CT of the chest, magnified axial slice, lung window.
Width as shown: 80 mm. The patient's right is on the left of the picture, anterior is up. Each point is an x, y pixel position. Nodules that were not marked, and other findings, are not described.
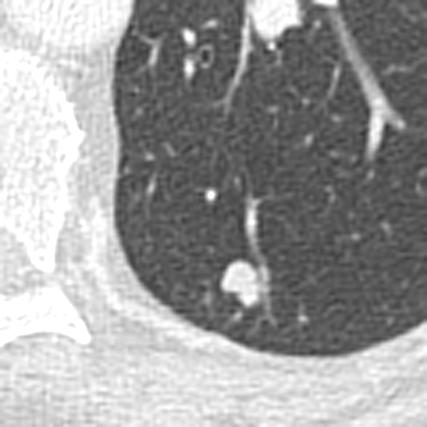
- Findings: There is a solid nodule in the lung, measuring about 9 mm. It is larger on the slices below.
- Position: It lies at (243, 282).